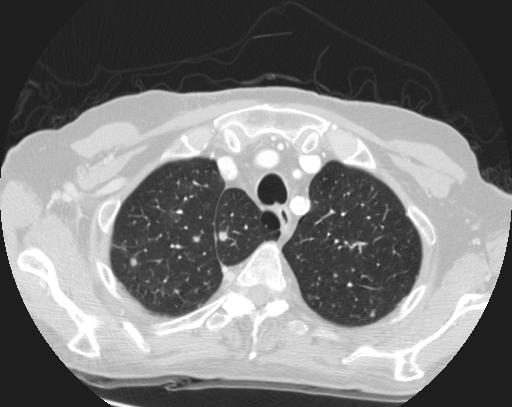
CT of the chest, contrast-enhanced, seven axial slices from top to bottom, lung window settings.
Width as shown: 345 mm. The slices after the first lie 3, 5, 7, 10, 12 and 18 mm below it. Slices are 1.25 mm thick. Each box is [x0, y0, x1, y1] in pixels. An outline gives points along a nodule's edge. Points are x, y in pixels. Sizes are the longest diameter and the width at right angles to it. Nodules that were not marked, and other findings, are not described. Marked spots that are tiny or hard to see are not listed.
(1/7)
There are four pulmonary nodules on this slice. (1) Nodule, 5 mm, in the right upper lung, surrounded by aerated lung, at (133, 261). (2) Nodule, 6 mm, in the right upper zone, surrounded by aerated lung, within [193, 235, 200, 241]. (3) Nodule, 7 mm, in the right upper lung, away from the chest wall, within [219, 231, 228, 239]. (4) Nodule, 5 mm, in the left upper zone, posterior, close to the pleura, within [371, 310, 377, 317].
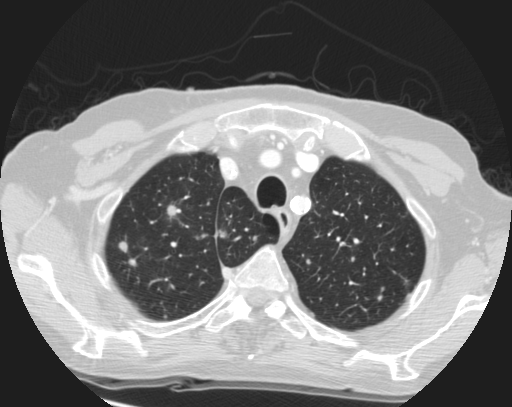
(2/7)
There are six pulmonary nodules on this slice. (1) Nodule, 7 mm, in the right upper lung, peripheral, within [119, 242, 127, 252]. (2) 5 mm nodule in the right upper lung, away from the chest wall, within [129, 260, 136, 266]. (3) Nodule, 8 mm, in the upper zone of the right lung, surrounded by aerated lung, within [167, 205, 177, 215]. (4) 6 mm nodule in the right upper zone, within [220, 231, 227, 237]. (5) 5 mm nodule in the left upper zone, away from the chest wall, at (308, 261). (6) 4 mm nodule in the left upper lung, away from the chest wall, at (353, 258).
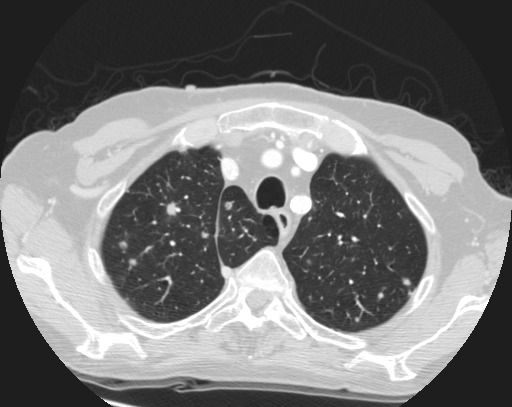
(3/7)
Eight nodules are seen on this slice. (1) 5 mm nodule in the right upper zone, within [120, 242, 127, 249]. (2) 6 mm nodule in the upper zone of the right lung, away from the chest wall, within [130, 258, 137, 265]. (3) Nodule, 8 by 6 mm, in the right upper zone, within [167, 204, 174, 215]. (4) 6 mm nodule in the right upper zone, away from the chest wall, within [200, 232, 207, 239]. (5) Nodule, 6 mm, in the right upper lung, away from the chest wall, within [226, 202, 232, 209]. (6) 4 mm nodule in the left upper zone, at (308, 261). (7) Nodule, 4 mm, in the left upper lung, posteriorly, at (381, 295). (8) Nodule, 6 mm, in the left upper lung, posteriorly, within [403, 278, 411, 286].
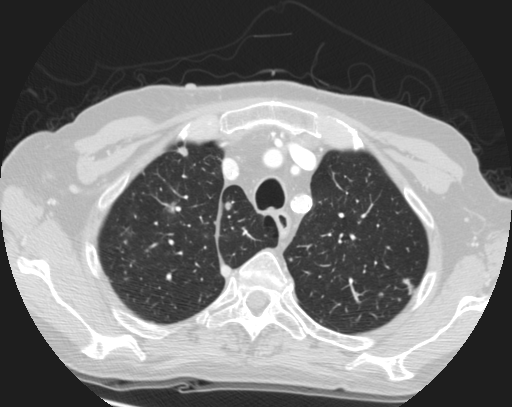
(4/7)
This slice shows at least four nodules. (1) Nodule, 6 mm, in the upper zone of the right lung, within [168, 204, 175, 212]. (2) 8 by 6 mm nodule in the right upper lung, anterior, subpleural, within [178, 146, 188, 156]. (3) Nodule, 6 mm, in the right upper lung, away from the chest wall, within [225, 202, 232, 210]. (4) Cluster of touching nodules or irregular nodule, 12 by 6 mm, in the left upper lung, posterior, against the costal pleura, outline 402,278 401,280 408,284 409,294 413,288 413,285 409,282 409,279.
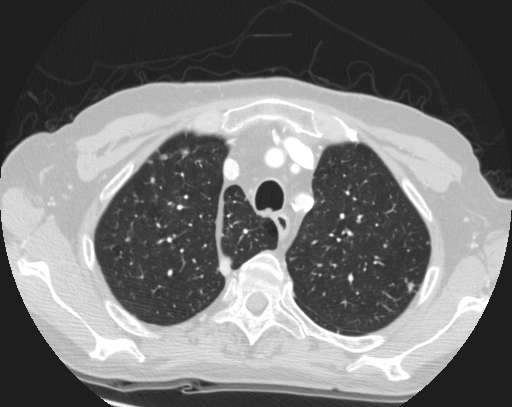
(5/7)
Four nodules are seen on this slice. (1) 5 by 3 mm nodule in the right upper lung, anteriorly, within [160, 155, 167, 159]. (2) 4 mm nodule in the right upper zone, anteriorly, at (186, 152). (3) Nodule, 3 mm, in the upper zone of the left lung, surrounded by aerated lung, at (359, 220). (4) Nodule, 7 mm, in the left upper zone, posterior, abutting the pleura, within [407, 282, 415, 292].
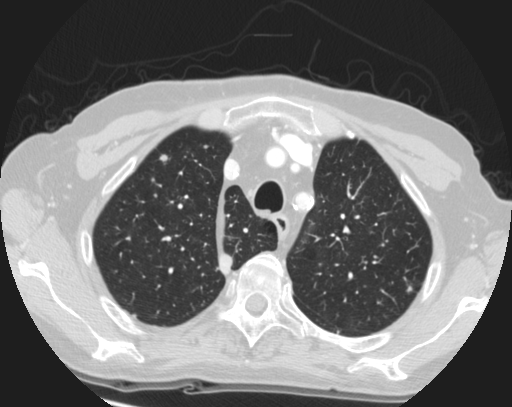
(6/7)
Three nodules are seen on this slice. (1) Nodule, 6 mm, in the upper zone of the right lung, anterior, peripheral, within [159, 154, 167, 162]. (2) Nodule, 5 mm, in the right upper zone, anterior, within [203, 145, 209, 149]. (3) Nodule, 6 by 4 mm, in the left upper zone, posteriorly, within [406, 286, 413, 292].
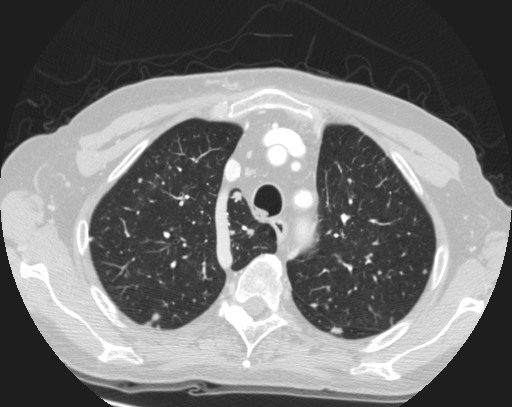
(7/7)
This slice shows at least ten nodules. (1) Nodule, 4 mm, in the upper zone of the right lung, at (92, 239). (2) 4 mm nodule in the right upper zone, peripheral, at (140, 180). (3) 13 by 7 mm cluster of touching nodules or irregular nodule in the right upper lung, posteriorly, abutting the pleura, outline 160,314 154,314 145,325 149,327 154,327 151,323 161,317. (4) 3 mm nodule in the right upper lung, posterior, against the costal pleura, at (158, 326). (5) 7 by 5 mm nodule in the upper zone of the right lung, against the mediastinum or hilum, within [233, 192, 241, 200]. (6) Nodule, 5 mm, surrounded by aerated lung, within [247, 229, 254, 235]. (7) 5 mm nodule in the left upper zone, posteriorly, within [310, 303, 317, 308]. (8) 9 by 6 mm nodule in the upper zone of the left lung, posterior, against the costal pleura, within [330, 326, 343, 334]. (9) Nodule, 4 mm, in the upper zone of the left lung, anteriorly, surrounded by aerated lung, at (350, 181). (10) 4 mm nodule in the left upper zone, abutting the pleura, at (425, 271).
Impression: Multiple pulmonary nodules in both lungs.